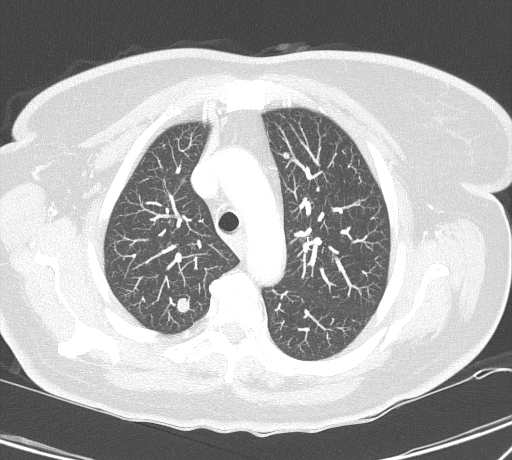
Thoracic CT, contrast-enhanced, axial maximum intensity projection, 9 mm slab, lung window settings.
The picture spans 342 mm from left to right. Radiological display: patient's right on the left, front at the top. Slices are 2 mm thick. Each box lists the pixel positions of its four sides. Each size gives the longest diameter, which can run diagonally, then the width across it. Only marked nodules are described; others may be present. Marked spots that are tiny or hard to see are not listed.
At least two nodules are seen on this projection. (1) 11 x 9 mm solid nodule in the upper zone of the right lung, posteriorly, within left=177, top=297, right=190, bottom=313. (2) 6 mm nodule in the upper zone of the left lung, anterior, within left=283, top=152, right=290, bottom=160.